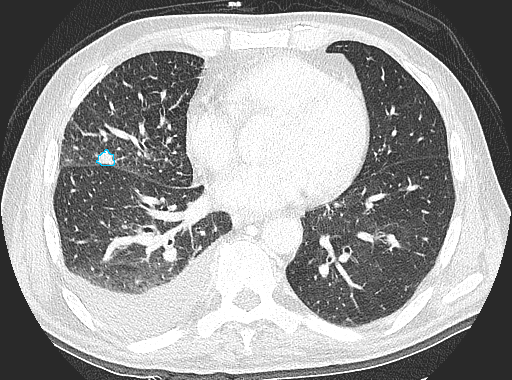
Thoracic CT, axial slice, lung window (level -550, width 1400 HU).
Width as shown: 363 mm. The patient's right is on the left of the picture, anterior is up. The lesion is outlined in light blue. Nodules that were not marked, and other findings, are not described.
Solid pulmonary nodule in the right lung, surrounded by aerated lung, about 12 x 11 mm. It is dense throughout, with no ground-glass part.